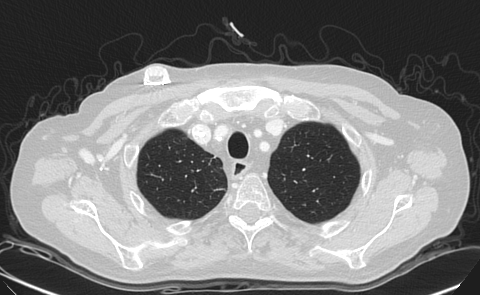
CT of the chest with intravenous contrast, series of four axial images, cranial to caudal, lung window settings.
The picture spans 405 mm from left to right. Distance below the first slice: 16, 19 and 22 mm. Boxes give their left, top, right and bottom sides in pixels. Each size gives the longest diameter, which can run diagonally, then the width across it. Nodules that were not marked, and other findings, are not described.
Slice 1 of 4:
No nodule is recorded at this level.
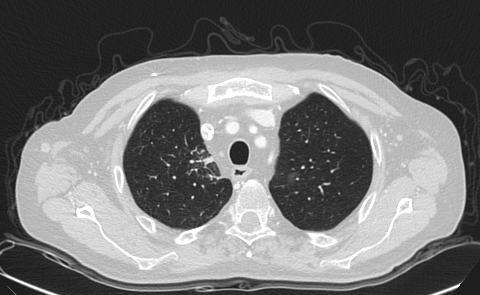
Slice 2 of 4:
Solid nodule in the upper zone of the right lung, about 8 by 6 mm. Position: left=203, top=158, right=213, bottom=165.
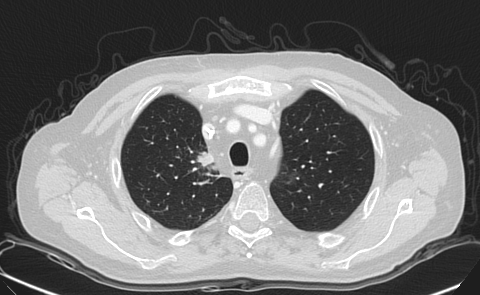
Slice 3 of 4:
It measures about 12 by 11 mm on this slice. It lies within left=199, top=154, right=213, bottom=165.
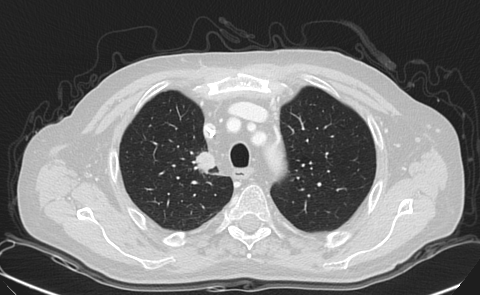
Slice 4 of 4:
At this level it is about 18 by 17 mm. Its bounding box is left=196, top=152, right=215, bottom=172.
Impression: Solid nodule in the upper zone of the right lung, up to 18 mm on these images.